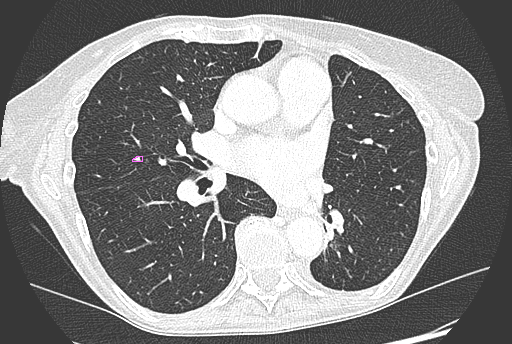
Thoracic CT, axial slice, lung window settings.
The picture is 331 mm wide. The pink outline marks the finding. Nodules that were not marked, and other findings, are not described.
Findings: This slice shows a nodule of about 5 x 3 mm in the right mid zone, surrounded by aerated lung.
Summary: Right mid zone: nodule, mean diameter 4 mm.